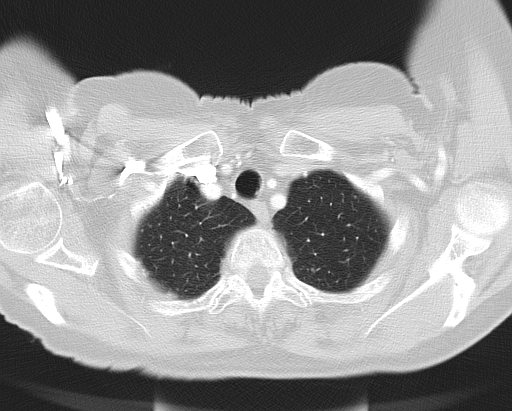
Thoracic CT with intravenous contrast, five axial slices from top to bottom, lung window settings.
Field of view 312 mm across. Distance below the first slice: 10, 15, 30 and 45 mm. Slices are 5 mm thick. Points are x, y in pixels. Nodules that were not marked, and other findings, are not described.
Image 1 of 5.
This slice shows two pulmonary nodules. (1) Nodule, 3 mm, in the left apical lung, posteriorly, close to the pleura, at (313, 270). (2) 2 mm nodule in the apical zone of the left lung, anteriorly, close to the pleura, at (355, 197).
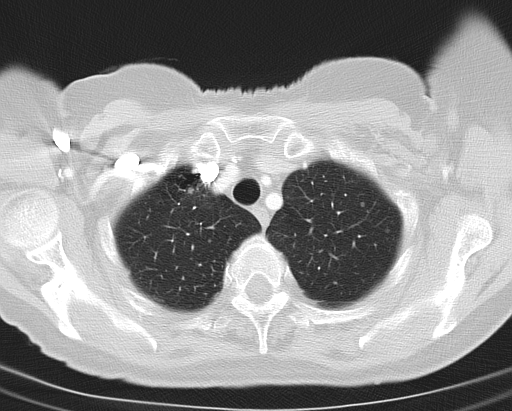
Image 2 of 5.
Four nodules are seen on this slice. (1) Nodule, 5 mm, in the right upper zone, anterior, at (191, 191). (2) 3 mm nodule in the apical zone of the right lung, surrounded by aerated lung, at (209, 240). (3) Nodule, 3 mm, in the left upper lung, surrounded by aerated lung, at (362, 204). (4) 4 mm nodule in the left apical zone, subpleural, at (387, 230).
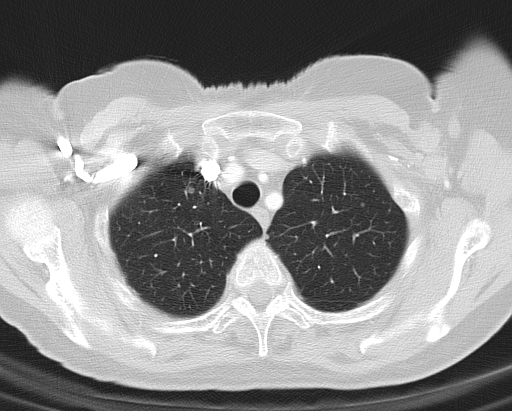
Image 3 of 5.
This slice shows three pulmonary nodules. (1) Nodule, 6 mm, in the upper zone of the right lung, anterior, at (191, 190). (2) 4 mm nodule, at (267, 237). (3) Nodule, 4 mm, in the left upper zone, surrounded by aerated lung, at (362, 205).
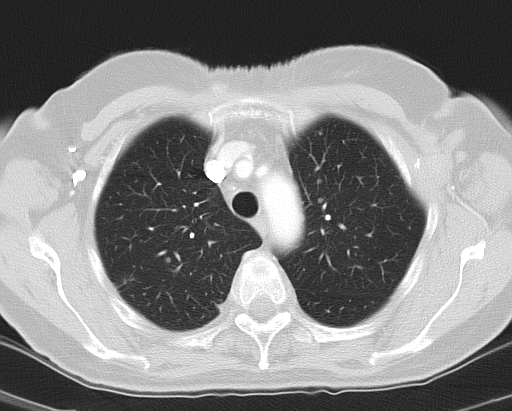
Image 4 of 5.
This slice shows four pulmonary nodules. (1) 5 mm nodule in the right upper zone, surrounded by aerated lung, at (168, 259). (2) Nodule, 4 mm, in the left upper zone, away from the chest wall, at (319, 181). (3) Nodule, 3 mm, in the left upper zone, anteriorly, subpleural, at (320, 133). (4) 5 mm nodule in the left upper zone, away from the chest wall, at (320, 200).
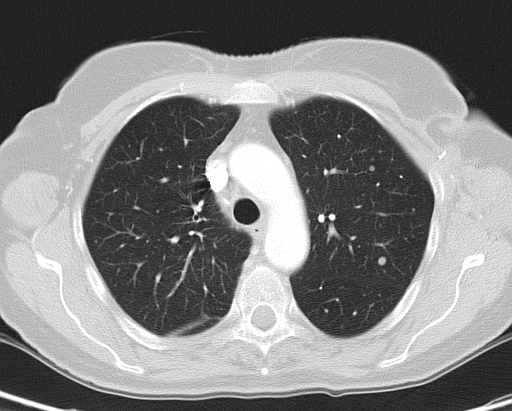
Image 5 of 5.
Five nodules are seen on this slice. (1) Nodule, 3 mm, in the right upper lung, peripheral, at (96, 241). (2) 2 mm nodule in the upper zone of the left lung, anteriorly, surrounded by aerated lung, at (372, 159). (3) 4 mm nodule in the upper zone of the left lung, away from the chest wall, at (372, 169). (4) Nodule, 5 mm, in the left upper lung, away from the chest wall, at (382, 261). (5) Nodule, 3 mm, in the upper zone of the left lung, close to the pleura, at (413, 209).
IMPRESSION: Multiple pulmonary nodules in both lungs.